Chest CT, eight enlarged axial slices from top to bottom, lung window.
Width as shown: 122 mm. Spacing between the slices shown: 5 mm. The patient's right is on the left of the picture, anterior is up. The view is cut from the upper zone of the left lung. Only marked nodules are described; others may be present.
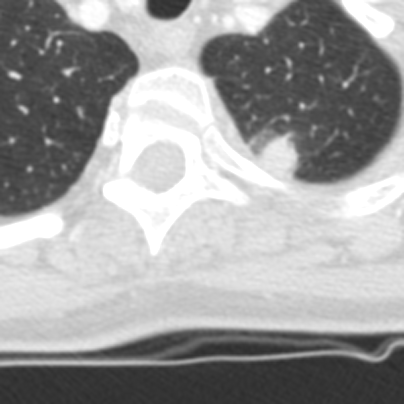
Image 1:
A solid mass is seen in the left upper zone; it measures about 1.8 x 1.3 cm on this slice. It is larger on the slices below.
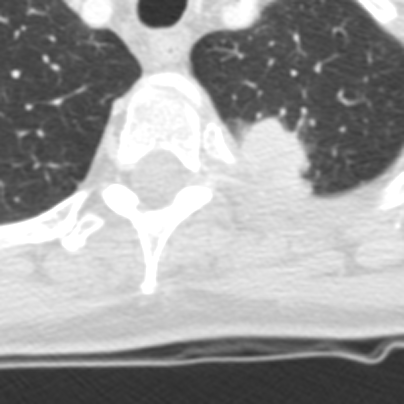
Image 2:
It measures about 3.0 x 1.6 cm on this slice. It is larger on the slices below.
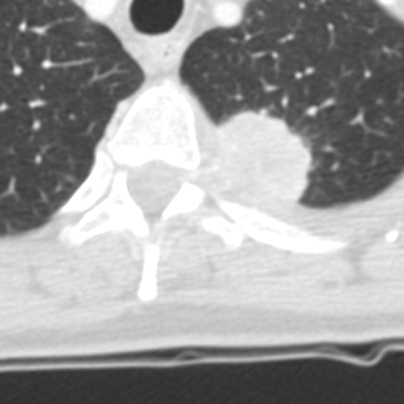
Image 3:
It measures about 3.4 x 2.0 cm on this slice.
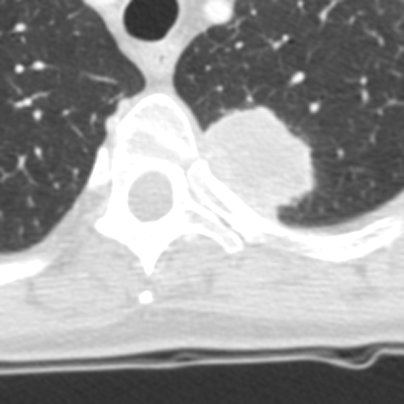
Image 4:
It measures about 3.7 x 3.0 cm on this slice. It is dense throughout, with no ground-glass part.
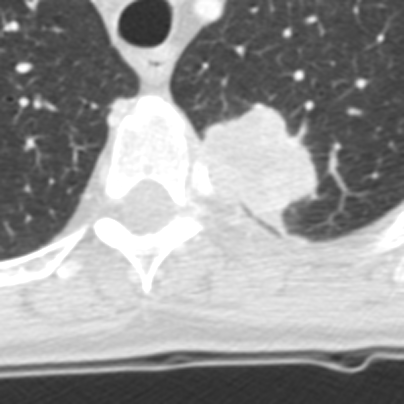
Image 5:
At this level it is about 4.0 x 3.2 cm.
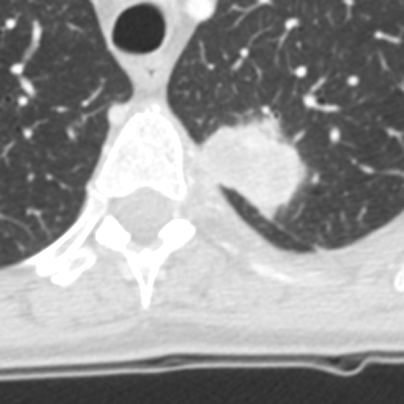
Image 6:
The mass measures about 3.4 x 3.1 cm here.
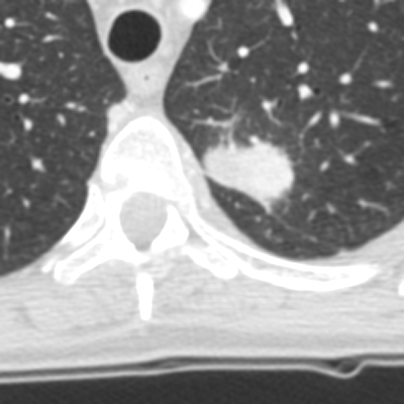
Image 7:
It measures about 2.9 x 2.0 cm on this slice.
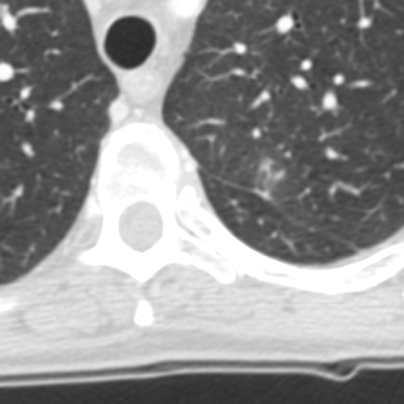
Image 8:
About 1.4 x 1.1 cm here. This slice passes near its lower edge.
Conclusion: Solid mass in the left upper lung. It is 4.0 x 3.2 cm at its widest and spans 38 mm craniocaudally.